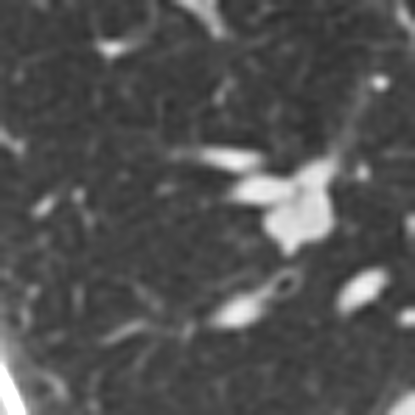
Thoracic CT, five magnified axial slices from top to bottom, lung window.
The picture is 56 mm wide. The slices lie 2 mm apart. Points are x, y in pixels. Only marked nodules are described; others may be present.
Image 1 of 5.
A solid nodule is seen in the lung; it measures about 8 x 6 mm on this slice. It lies at (316, 214).
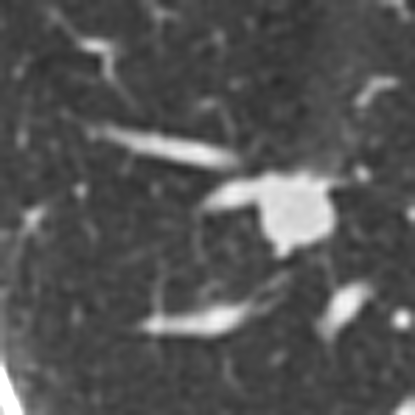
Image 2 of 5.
There is a solid nodule in the lung, away from the chest wall, measuring about 10 x 8 mm. It is dense throughout, with no ground-glass part.
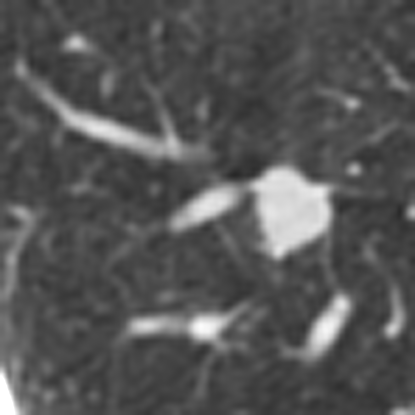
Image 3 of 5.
This slice shows a solid nodule of about 11 x 10 mm in the lung, away from the chest wall.
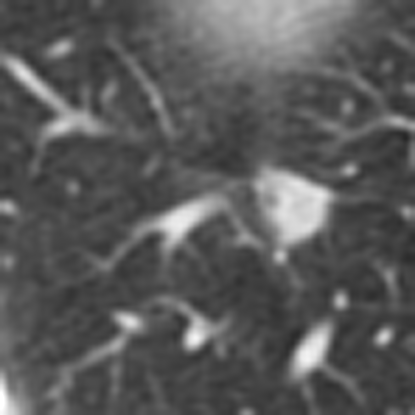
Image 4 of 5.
This slice shows a solid nodule of about 10 x 7 mm in the lung. It lies at (305, 207).
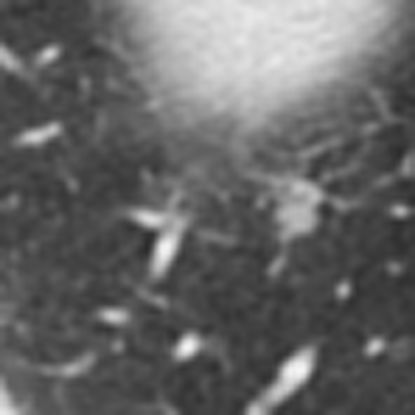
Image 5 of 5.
There is a solid nodule in the lung, measuring about 6 x 4 mm. It lies at (302, 223).
IMPRESSION: Solid nodule in the lung, up to 11 mm on these images.